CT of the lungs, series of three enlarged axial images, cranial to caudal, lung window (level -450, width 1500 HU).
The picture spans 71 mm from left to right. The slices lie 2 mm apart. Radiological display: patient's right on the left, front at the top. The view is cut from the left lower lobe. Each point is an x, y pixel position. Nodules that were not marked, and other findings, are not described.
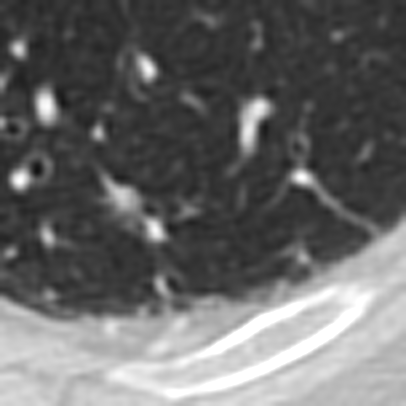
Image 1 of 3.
Solid pulmonary nodule in the left lower lobe, about 0.7 x 0.6 cm. It is larger on the slices below. Location on the image: (128, 201).
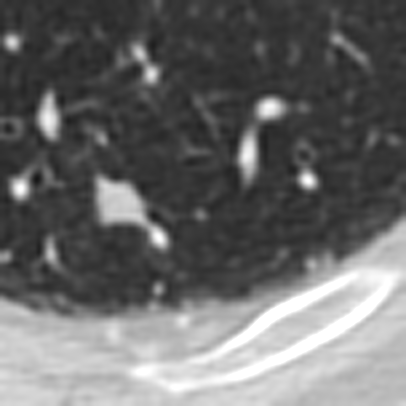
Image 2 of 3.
This slice shows a solid pulmonary nodule of about 1.2 x 0.8 cm in the left lower lobe.
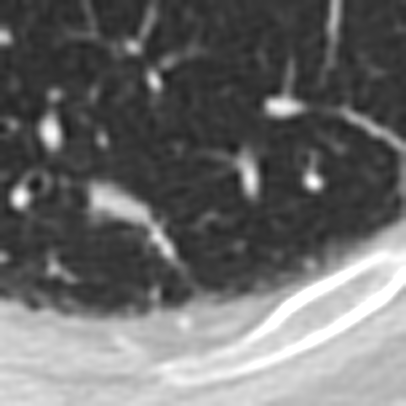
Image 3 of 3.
There is a solid pulmonary nodule in the left lower lobe, measuring about 1.2 x 0.7 cm.
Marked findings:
Solid pulmonary nodule in the left lower lobe. It has a volume of about 330 mm³ and a craniocaudal extent of 7 mm.